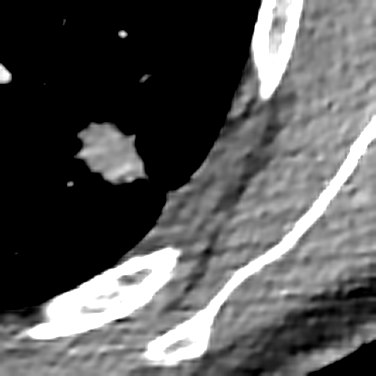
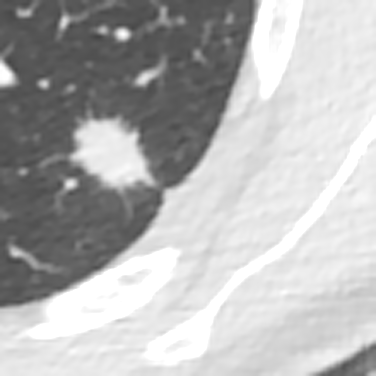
Thoracic CT, transverse slice, magnified, shown in a soft-tissue window and a lung window.
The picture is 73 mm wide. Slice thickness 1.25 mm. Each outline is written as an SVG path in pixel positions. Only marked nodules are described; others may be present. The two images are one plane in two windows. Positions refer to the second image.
Description: Solid nodule in the lung, peripheral, about 1.8 x 1.2 cm. It is dense throughout, with no ground-glass part. On the soft-tissue window it remains visible, about 70 HU. It lies about 3 mm from the chest wall pleura. Its outline runs through M79 128L72 155L94 180L111 187H131L156 179L146 152L125 127L91 123Z.
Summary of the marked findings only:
1.8 cm solid nodule in the lung.